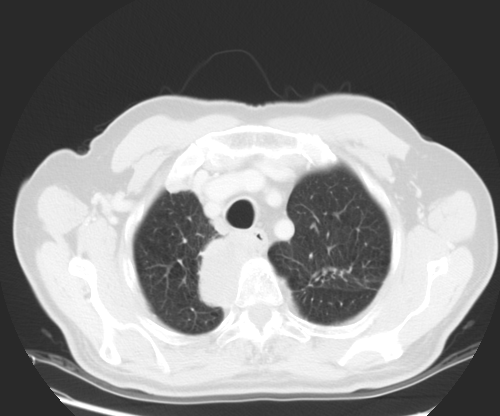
Chest CT, axial image through the upper lungs, lung window (level -550, width 1400 HU).
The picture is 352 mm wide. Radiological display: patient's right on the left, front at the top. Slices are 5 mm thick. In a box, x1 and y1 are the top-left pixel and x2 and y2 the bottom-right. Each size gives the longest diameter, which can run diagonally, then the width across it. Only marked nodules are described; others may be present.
On this image: Two lesions are seen on this slice. (1) Solid lesion, 17 by 12 mm, in the right upper zone, anterior, within x1=165 y1=177 x2=189 y2=193. (2) Solid mass, 67 by 40 mm, in the right upper lobe, abutting the mediastinal or hilar structures, within x1=199 y1=219 x2=250 y2=313.
Conclusion: Multiple pulmonary lesions in the right lung, up to 67 mm here.